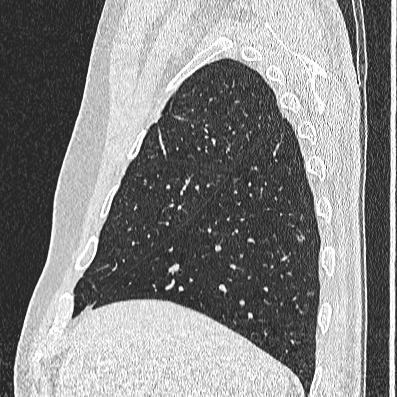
Thoracic CT, sagittal reconstruction, lung window (level -500, width 1500 HU).
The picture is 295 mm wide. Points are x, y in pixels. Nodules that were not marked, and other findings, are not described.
- Findings: There is a nodule in the lung, posterior, measuring about 6 mm.
- Position: (302, 237).